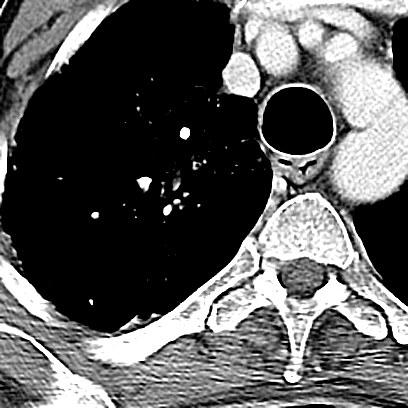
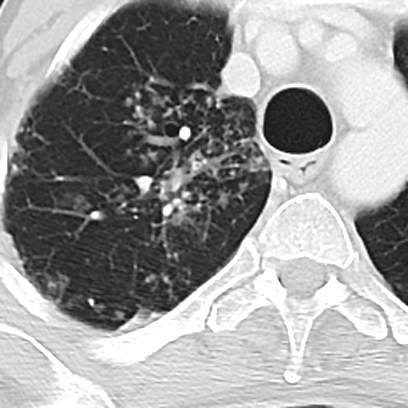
Chest CT, axial image, magnified, mediastinal window, then lung window.
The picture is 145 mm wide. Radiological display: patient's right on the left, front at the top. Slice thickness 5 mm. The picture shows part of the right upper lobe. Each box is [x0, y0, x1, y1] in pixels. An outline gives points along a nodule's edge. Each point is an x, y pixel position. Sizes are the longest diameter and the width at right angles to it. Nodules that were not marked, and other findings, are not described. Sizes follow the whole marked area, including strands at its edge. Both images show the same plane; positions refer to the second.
This slice shows at least four lesions. (1) Cluster of touching nodules or irregular nodule, 1.4 x 1.0 cm, in the right lung, abutting the pleura, outline 43,273 48,298 61,305 67,276 58,273 54,279. (2) Pulmonary nodule, 0.4 x 0.4 cm, in the right lung, surrounded by aerated lung, within [198, 192, 208, 201]. (3) Irregular mass or group of merging nodules, 4.1 x 1.9 cm, in the right upper lobe, outline 268,162 251,136 235,141 225,127 223,139 209,140 212,153 197,150 167,171 158,200 204,175 230,182 267,169. (4) 0.6 x 0.4 cm pulmonary nodule in the right lung, surrounded by aerated lung, within [216, 193, 228, 208].